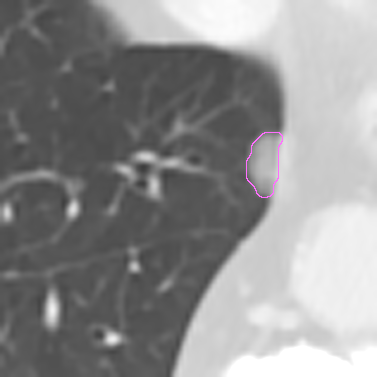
Thoracic CT, targeted transverse slice, lung window settings.
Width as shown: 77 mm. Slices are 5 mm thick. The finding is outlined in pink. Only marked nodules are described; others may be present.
On this image: This slice shows a solid nodule of about 13 by 6 mm in the lung.